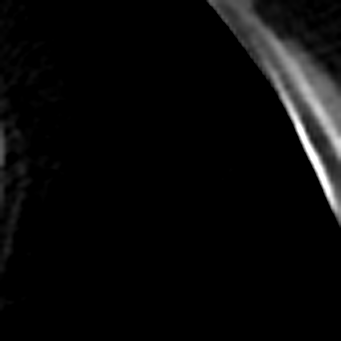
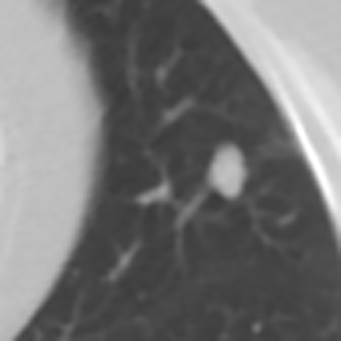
Chest CT, magnified axial image, shown in a soft-tissue window and a lung window.
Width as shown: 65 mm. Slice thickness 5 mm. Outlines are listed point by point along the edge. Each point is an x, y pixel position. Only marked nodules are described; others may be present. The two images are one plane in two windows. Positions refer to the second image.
{"findings": "There is a nodule in the lung, peripheral, measuring about 1.1 x 0.7 cm.", "position": "Its outline runs through 226,146 211,173 211,187 224,201 236,202 247,186 247,158 240,146.", "impression": "Nodule in the lung, 1.1 cm."}